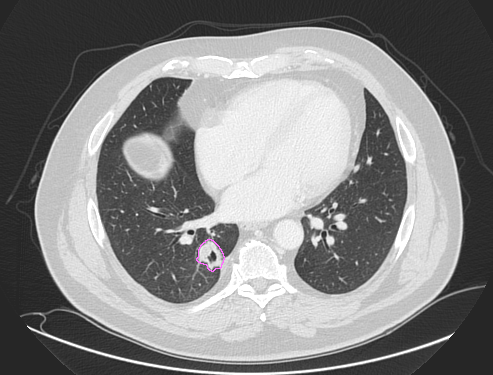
Thoracic CT, contrast-enhanced, axial image, lung window (level -500, width 1500 HU).
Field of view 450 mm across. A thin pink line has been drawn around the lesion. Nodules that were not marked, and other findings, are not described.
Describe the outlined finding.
Solid nodule in the right lung, posteriorly, about 28 by 24 mm.